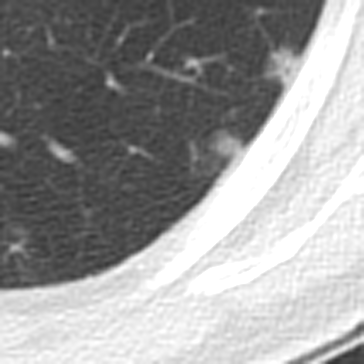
CT of the lungs, enlarged transverse slice, lung window.
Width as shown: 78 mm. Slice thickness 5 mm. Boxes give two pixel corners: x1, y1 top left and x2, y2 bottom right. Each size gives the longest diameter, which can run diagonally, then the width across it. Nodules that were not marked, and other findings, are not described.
Findings: This slice shows two pulmonary nodules. (1) Nodule, 7 mm, within x1=211 y1=133 x2=241 y2=159. (2) 7 mm nodule, within x1=269 y1=51 x2=295 y2=81.
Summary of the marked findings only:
Two pulmonary nodules, the largest 7 mm on this slice.